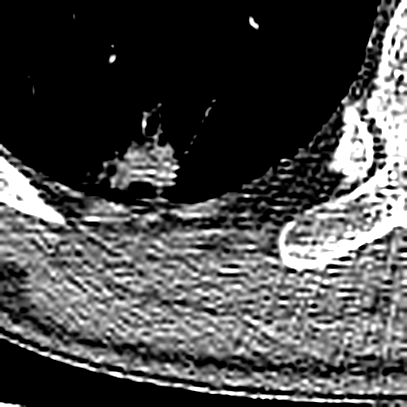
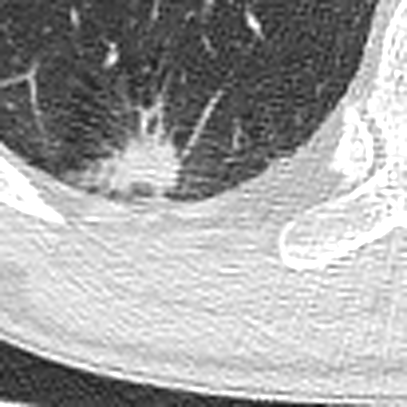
CT of the chest, axial image, magnified, shown in a soft-tissue window and a lung window.
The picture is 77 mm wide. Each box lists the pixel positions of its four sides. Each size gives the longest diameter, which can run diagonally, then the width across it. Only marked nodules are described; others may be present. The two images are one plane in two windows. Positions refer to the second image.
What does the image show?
Solid nodule in the lung, in contact with the chest wall pleura, about 17 by 12 mm.
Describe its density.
On the soft-tissue window it remains visible, about 30 HU.
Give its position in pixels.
It lies within left=91, top=135, right=181, bottom=193.